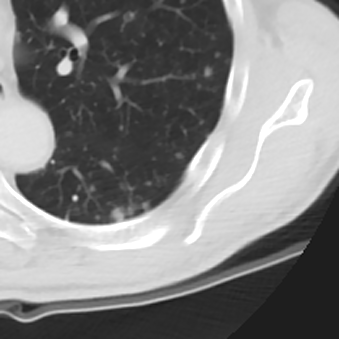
CT of the lungs, five enlarged axial slices from top to bottom, lung window settings.
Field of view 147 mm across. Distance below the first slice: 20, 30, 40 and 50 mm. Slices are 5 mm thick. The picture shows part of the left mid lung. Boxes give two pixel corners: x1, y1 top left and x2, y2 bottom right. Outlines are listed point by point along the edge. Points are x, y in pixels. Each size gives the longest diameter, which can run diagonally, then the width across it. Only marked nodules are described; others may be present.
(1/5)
There are three pulmonary nodules on this slice. (1) Lesion, 2.0 x 0.8 cm, in the left mid lung, outline 151,199 136,203 133,206 117,206 111,210 109,216 113,220 132,218 140,210 148,210 151,207. (2) Pulmonary nodule, 0.4 x 0.4 cm, in the left lung, subpleural, within x1=176 y1=152 x2=184 y2=161. (3) 0.6 x 0.4 cm pulmonary nodule in the left lung, within x1=204 y1=67 x2=213 y2=78.
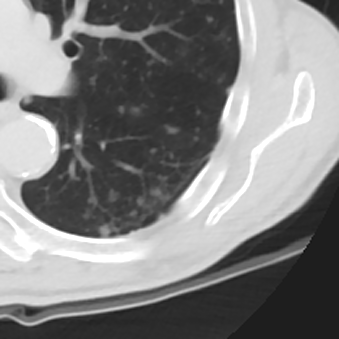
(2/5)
At least five nodules are seen on this slice. (1) Pulmonary nodule, 0.4 x 0.3 cm, in the left lung, within x1=89 y1=198 x2=98 y2=205. (2) 0.7 x 0.6 cm pulmonary nodule in the left lung, outline 112,190 108,202 118,202 122,195 117,190. (3) Pulmonary nodule, 0.5 x 0.4 cm, in the left lung, away from the chest wall, within x1=131 y1=107 x2=141 y2=116. (4) Cluster of touching nodules or irregular nodule, 1.1 x 0.6 cm, in the mid zone of the left lung, outline 146,196 140,196 136,199 136,208 128,213 135,218 138,217 139,209 147,204. (5) 0.9 x 0.5 cm pulmonary nodule in the left lung, surrounded by aerated lung, outline 163,127 170,135 182,133 182,128 167,125.
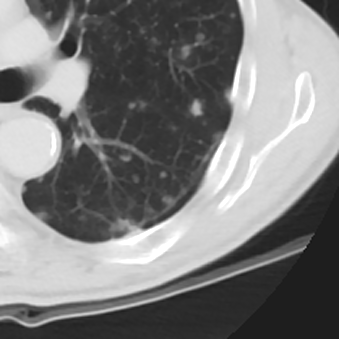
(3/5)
Ten nodules are seen on this slice. (1) 0.6 x 0.5 cm pulmonary nodule in the left lung, against the mediastinum or hilum, within x1=36 y1=211 x2=49 y2=221. (2) 1.5 x 0.8 cm lesion in the left mid zone, outline 109,227 112,231 123,234 137,234 143,231 139,225 125,219 124,216 118,218. (3) 0.5 x 0.4 cm pulmonary nodule in the left lung, surrounded by aerated lung, within x1=133 y1=174 x2=140 y2=184. (4) 0.4 x 0.3 cm pulmonary nodule in the left lung, surrounded by aerated lung, within x1=140 y1=101 x2=148 y2=106. (5) Pulmonary nodule, 0.4 x 0.4 cm, in the left lung, within x1=159 y1=172 x2=166 y2=179. (6) 0.6 x 0.4 cm pulmonary nodule in the left lung, within x1=164 y1=196 x2=175 y2=205. (7) 0.7 x 0.4 cm pulmonary nodule in the left lung, within x1=182 y1=45 x2=190 y2=59. (8) 0.9 x 0.7 cm pulmonary nodule in the left lung, close to the pleura, within x1=190 y1=97 x2=202 y2=116. (9) 0.5 x 0.4 cm pulmonary nodule in the left lung, surrounded by aerated lung, within x1=195 y1=34 x2=205 y2=43. (10) Pulmonary nodule, 0.4 x 0.3 cm, in the left lung, abutting the pleura, within x1=231 y1=12 x2=237 y2=18.
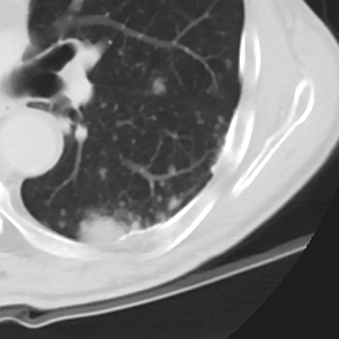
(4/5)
At least five lesions are seen on this slice. (1) Lesion, 3.1 x 1.7 cm, in the left mid lung, abutting the pleura, outline 76,240 84,246 115,244 139,233 145,223 138,214 121,209 93,209 83,216 76,233. (2) Pulmonary nodule, 0.7 x 0.6 cm, in the left lung, within x1=154 y1=78 x2=166 y2=93. (3) 0.4 x 0.3 cm irregular nodule or cluster of touching nodules in the left lung, abutting the pleura, within x1=157 y1=195 x2=164 y2=203. (4) Pulmonary nodule, 0.4 x 0.3 cm, in the left lung, at (162, 183). (5) 0.7 x 0.5 cm pulmonary nodule in the left lung, against the costal pleura, within x1=167 y1=196 x2=179 y2=210.
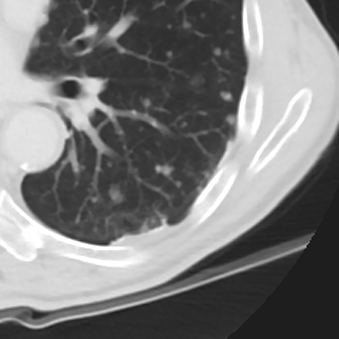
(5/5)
This slice shows nine pulmonary nodules. (1) Lesion, 0.9 x 0.6 cm, in the left mid zone, outline 112,187 109,190 109,198 119,207 122,205 124,197. (2) 0.4 x 0.4 cm pulmonary nodule in the left lung, away from the chest wall, within x1=141 y1=101 x2=151 y2=109. (3) Pulmonary nodule, 0.7 x 0.6 cm, in the left lung, outline 171,166 169,164 156,165 154,170 158,175 167,177. (4) 0.4 x 0.3 cm pulmonary nodule in the left lung, surrounded by aerated lung, within x1=167 y1=50 x2=174 y2=59. (5) Pulmonary nodule, 0.4 x 0.4 cm, in the left lung, close to the pleura, within x1=174 y1=181 x2=182 y2=189. (6) Pulmonary nodule, 0.5 x 0.4 cm, in the left lung, surrounded by aerated lung, within x1=183 y1=23 x2=192 y2=31. (7) Pulmonary nodule, 0.4 x 0.4 cm, in the left lung, peripheral, within x1=213 y1=49 x2=221 y2=57. (8) 0.4 x 0.3 cm pulmonary nodule in the left lung, close to the pleura, within x1=224 y1=94 x2=231 y2=103. (9) 0.6 x 0.5 cm pulmonary nodule in the left lung, in contact with the chest wall pleura, within x1=225 y1=115 x2=236 y2=127.
Conclusion: Multiple pulmonary lesions in the left lung.